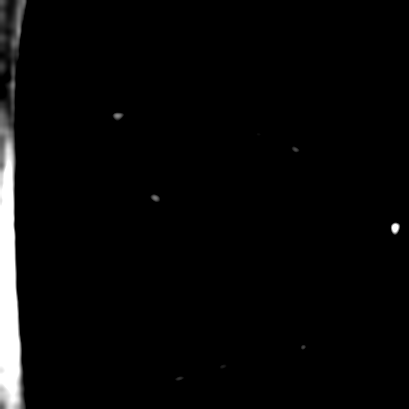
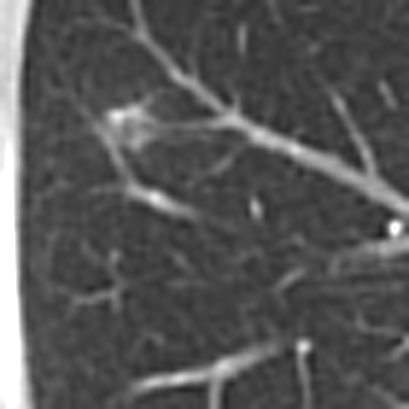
CT of the chest, magnified transverse slice, mediastinal window, then lung window.
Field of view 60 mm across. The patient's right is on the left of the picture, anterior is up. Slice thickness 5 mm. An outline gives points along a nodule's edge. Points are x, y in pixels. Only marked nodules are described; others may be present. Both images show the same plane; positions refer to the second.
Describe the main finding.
Nodule in the lung, about 11 x 8 mm.
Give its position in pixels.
Its edge follows (100, 119) (100, 131) (119, 150) (165, 155) (148, 150) (162, 125) (149, 106) (116, 105).